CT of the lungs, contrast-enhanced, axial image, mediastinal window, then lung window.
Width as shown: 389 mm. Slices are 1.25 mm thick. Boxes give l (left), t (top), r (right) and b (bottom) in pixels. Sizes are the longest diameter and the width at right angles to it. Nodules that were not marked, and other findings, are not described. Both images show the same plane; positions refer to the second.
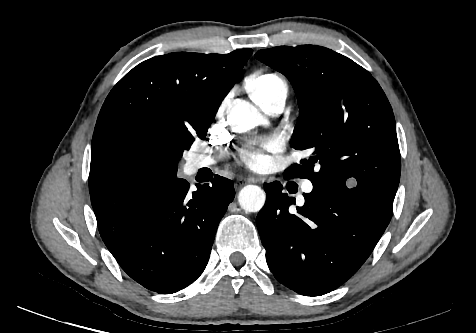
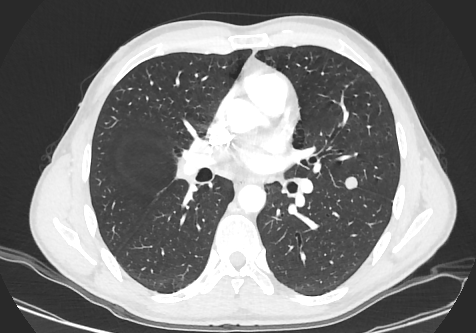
{"findings": "This slice shows a round solid pulmonary nodule of about 1.2 x 1.0 cm in the mid zone of the left lung, surrounded by aerated lung.", "appearance": "On the soft-tissue window it remains visible, about 20 HU.", "position": "l=346, t=176, r=357, b=189.", "impression": "Left mid lung: solid pulmonary nodule, 1.2 cm."}